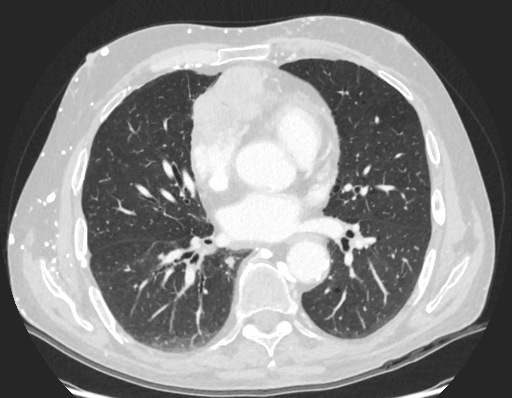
CT of the chest, five axial slices from top to bottom, lung window (level -500, width 1500 HU).
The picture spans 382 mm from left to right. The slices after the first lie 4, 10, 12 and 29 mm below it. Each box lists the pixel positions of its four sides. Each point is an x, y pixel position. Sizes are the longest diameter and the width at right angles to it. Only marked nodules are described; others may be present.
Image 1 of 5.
There is a solid nodule in the right lung, measuring about 5 mm. This slice passes near its upper edge. Location on the image: (230, 261).
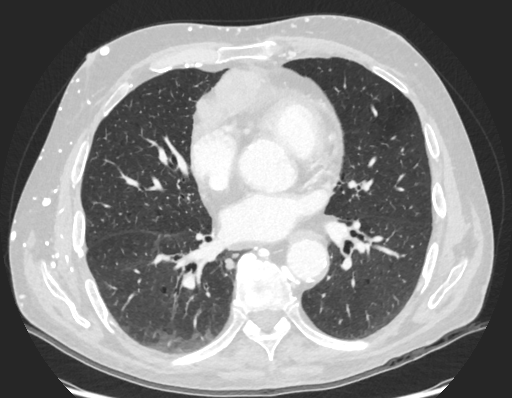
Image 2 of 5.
About 8 by 5 mm here. It is of uniform soft-tissue density and hides the vessels within it. It lies within left=226, top=259, right=233, bottom=268.
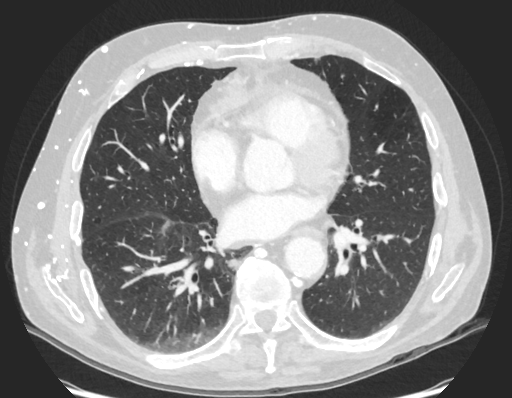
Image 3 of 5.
At this level it is about 7 by 5 mm. Location on the image: left=231, top=260, right=238, bottom=267.
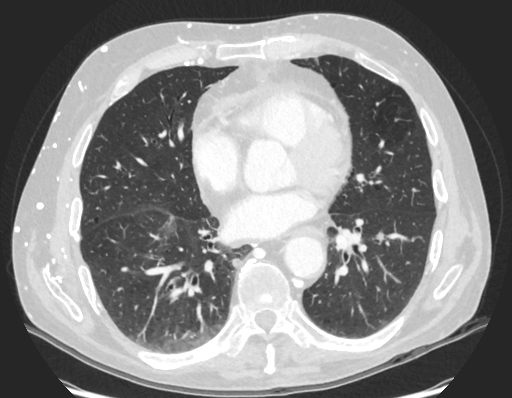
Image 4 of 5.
About 5 mm here. It is larger on the slices above. Position: (237, 262).
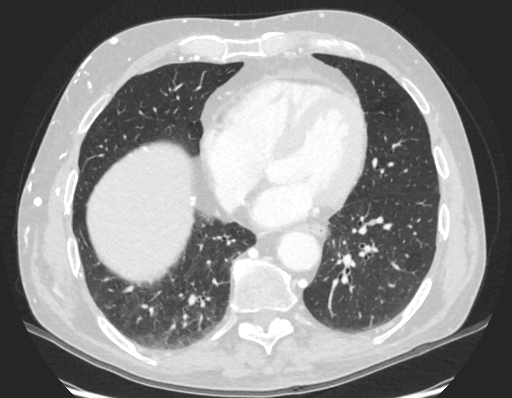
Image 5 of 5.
No marked nodule on this slice.
IMPRESSION: Solid nodule in the right lung, up to 8 mm on these images.